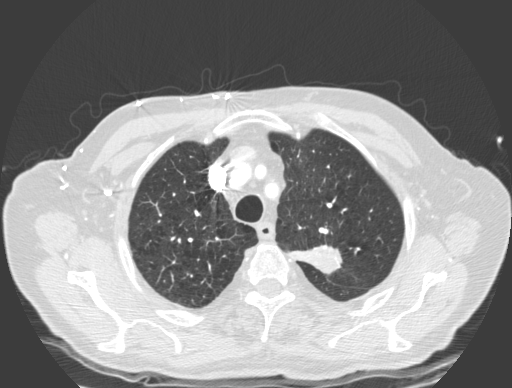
CT of the lungs, axial slice, lung window (level -600, width 1600 HU).
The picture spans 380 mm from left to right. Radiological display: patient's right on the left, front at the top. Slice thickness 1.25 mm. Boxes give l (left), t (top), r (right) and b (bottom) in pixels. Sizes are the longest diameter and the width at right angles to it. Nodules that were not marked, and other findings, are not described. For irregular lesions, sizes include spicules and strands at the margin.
On this image: Irregular solid lung mass in the left lung, posterior, about 4.0 x 2.0 cm. It is of uniform soft-tissue density and hides the vessels within it. Position: l=288, t=245, r=340, b=272.
Conclusion: Left lung: solid lung mass, 4.0 cm.